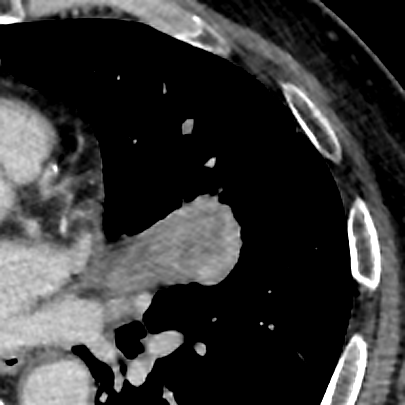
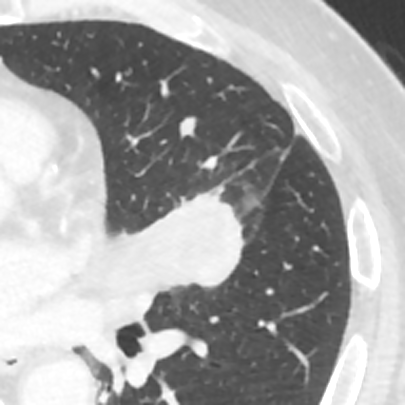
Chest CT, several views of one mass.
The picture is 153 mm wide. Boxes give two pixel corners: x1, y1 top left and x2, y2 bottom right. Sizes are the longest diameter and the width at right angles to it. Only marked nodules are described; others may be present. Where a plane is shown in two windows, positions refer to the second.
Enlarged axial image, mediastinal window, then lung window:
There is a solid mass in the lung, measuring about 5.9 x 3.9 cm. It is dense throughout, with no ground-glass part. On the soft-tissue window it remains visible, about 40 HU. Its bounding box is x1=103 y1=186 x2=244 y2=294.
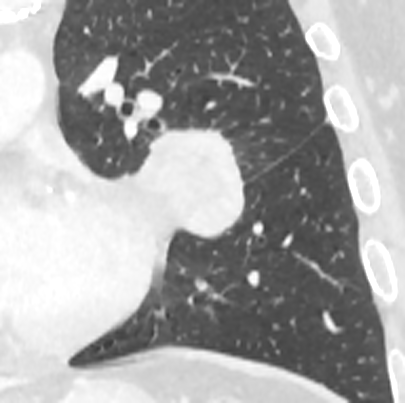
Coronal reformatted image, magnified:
This plane shows a solid mass of about 4.6 x 4.2 cm in the lung. Location on the image: x1=128 y1=129 x2=245 y2=240.
Summary: Solid mass in the lung. It is 5.9 x 3.9 cm at its widest and spans 46 mm craniocaudally.